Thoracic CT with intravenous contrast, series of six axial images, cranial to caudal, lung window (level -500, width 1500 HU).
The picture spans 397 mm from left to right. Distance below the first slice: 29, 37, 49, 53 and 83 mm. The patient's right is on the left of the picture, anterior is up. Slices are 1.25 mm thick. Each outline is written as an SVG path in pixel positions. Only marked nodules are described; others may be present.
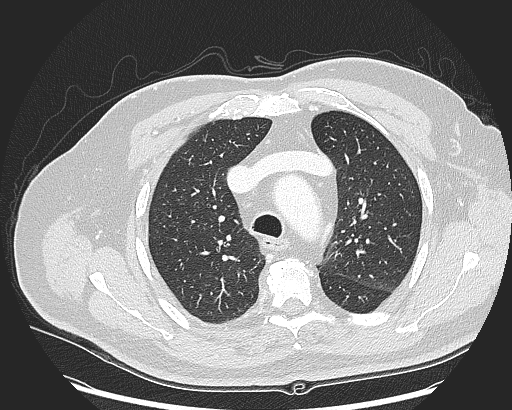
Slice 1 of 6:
No nodule is recorded at this level.
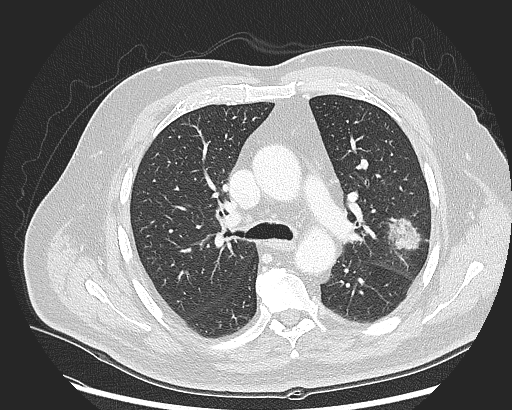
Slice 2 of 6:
There is a solid mass in the left mid zone, measuring about 31 x 26 mm. Its edge follows M391 218L388 222V230L386 235V242L388 246L391 249L416 248L419 245L422 236L419 234L414 226L406 219Z.
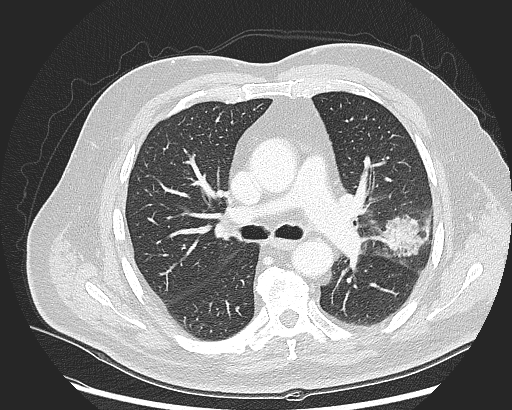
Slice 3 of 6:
It measures about 39 x 34 mm on this slice. Outline: M407 214L393 219H388L385 229L374 238H378L394 256L415 255L424 244V241L418 234L420 230L418 222Z.
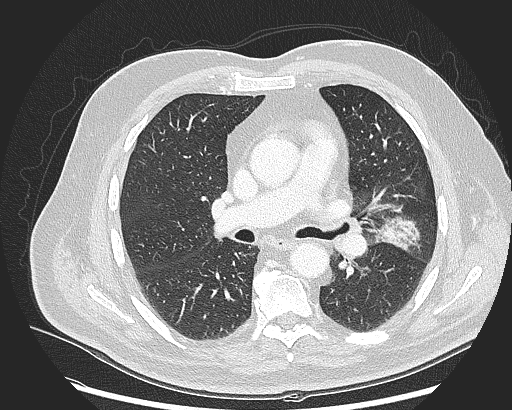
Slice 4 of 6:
The mass measures about 41 x 27 mm here. Its outline runs through M369 230L375 235L377 243L396 246L406 252H408V246L417 247L420 240V233L414 223L401 216L389 217L377 228Z.
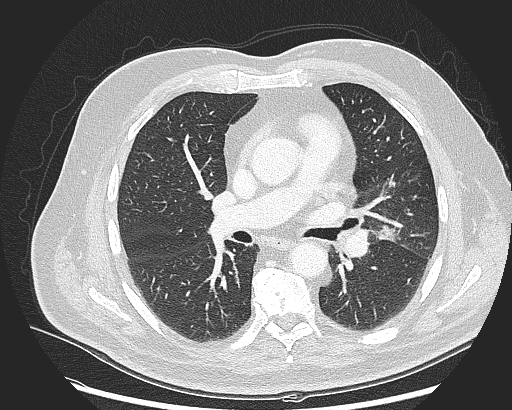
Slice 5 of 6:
At this level it is about 19 x 14 mm. It is larger on the slices above. Its outline runs through M382 224V228L378 232L379 239H388L395 243L397 240H400V237L394 228L390 229L387 224Z.
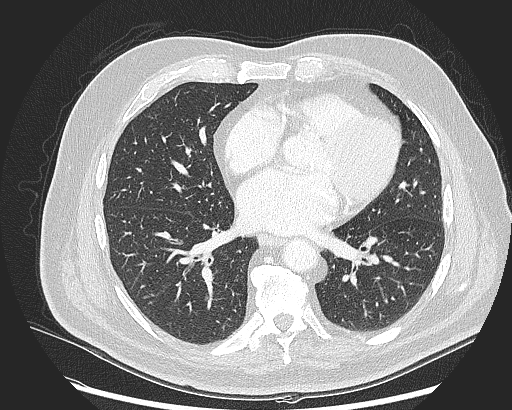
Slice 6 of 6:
No nodule is marked on this slice.
Impression: Solid mass in the left mid lung, up to 41 mm on these images.